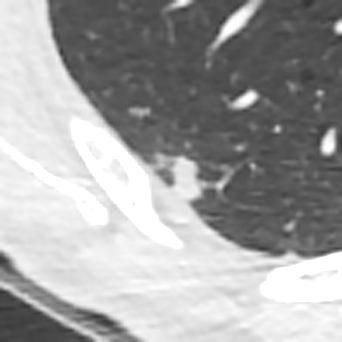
CT of the lungs, six enlarged axial slices from top to bottom, lung window.
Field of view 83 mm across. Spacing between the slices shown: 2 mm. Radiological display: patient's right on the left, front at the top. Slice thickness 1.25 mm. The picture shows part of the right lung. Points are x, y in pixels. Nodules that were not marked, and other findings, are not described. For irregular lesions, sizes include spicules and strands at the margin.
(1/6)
Solid nodule in the right lung, about 14 x 9 mm.
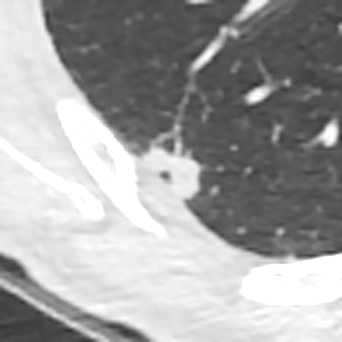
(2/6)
Solid nodule in the right lung, about 16 x 10 mm.
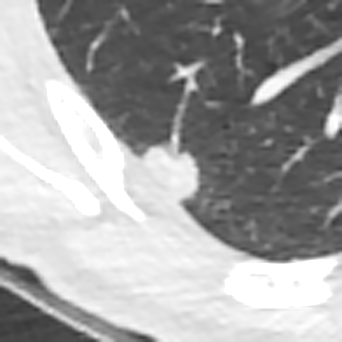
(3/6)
Solid nodule in the right lung, in contact with the chest wall pleura, about 16 x 11 mm.
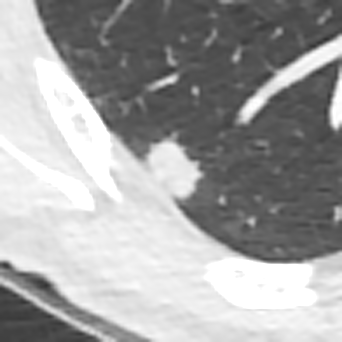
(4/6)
Solid nodule in the right lung, in contact with the chest wall pleura, about 16 x 12 mm. It is dense throughout, with no ground-glass part.
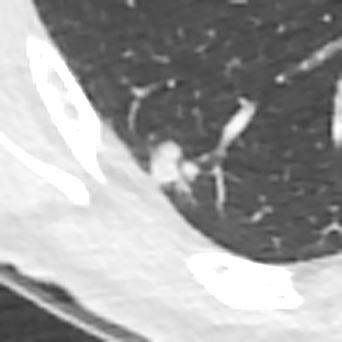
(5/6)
A solid nodule is seen in the right lung; it measures about 13 x 10 mm on this slice.
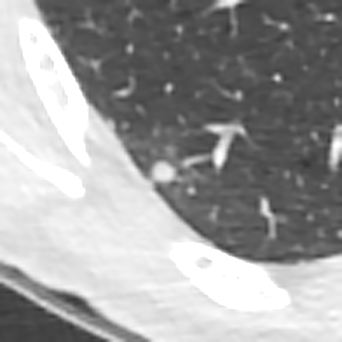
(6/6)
Solid nodule in the right lung, about 8 mm. This slice passes near its lower edge. Position: (163, 171).
Summary: Solid nodule in the right lung. It measures 16 x 12 mm on its widest slice and 13 mm from top to bottom, volume about 1.2 mL.